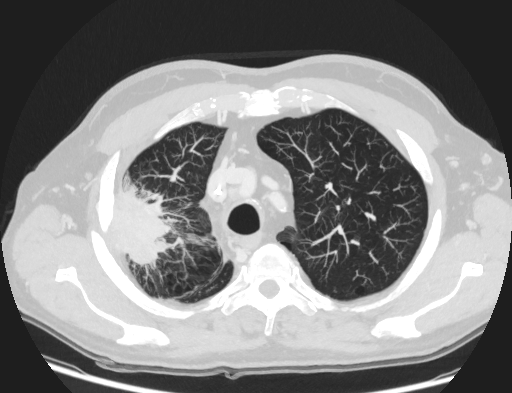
CT of the lungs, contrast-enhanced, axial maximum intensity projection, 9 mm slab, lung window settings.
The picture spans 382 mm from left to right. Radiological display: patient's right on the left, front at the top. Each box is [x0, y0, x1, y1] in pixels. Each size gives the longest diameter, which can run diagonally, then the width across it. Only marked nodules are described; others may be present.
Findings: This projection shows a solid mass of about 68 x 54 mm in the right upper lobe. Location on the image: [102, 180, 172, 266].
IMPRESSION: 68 mm solid mass in the right upper lobe.